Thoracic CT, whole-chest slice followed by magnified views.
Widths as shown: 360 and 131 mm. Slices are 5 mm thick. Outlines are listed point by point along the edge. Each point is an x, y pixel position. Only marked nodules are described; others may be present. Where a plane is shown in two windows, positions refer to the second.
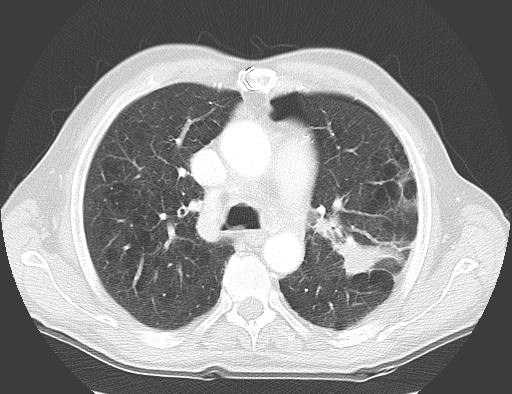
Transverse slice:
Solid mass in the left lung, about 36 x 24 mm. Outline: 337,250 337,252 344,260 345,270 348,276 364,272 371,268 376,262 381,261 388,257 385,256 376,248 364,246 358,243 347,243.
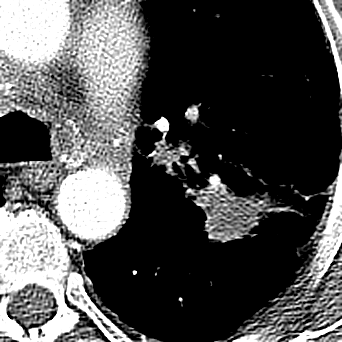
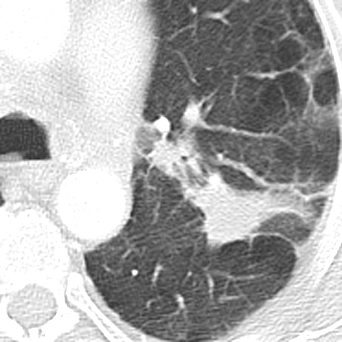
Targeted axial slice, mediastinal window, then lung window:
Solid mass in the left lung, about 36 x 24 mm. It is dense throughout, with no ground-glass part. It is of soft-tissue attenuation, about 40 HU. Its outline runs through 191,199 204,217 206,236 212,247 241,240 255,232 263,222 285,212 263,195 241,191 231,186 210,186.
Summary: Solid mass in the left lung, up to 36 mm on these images.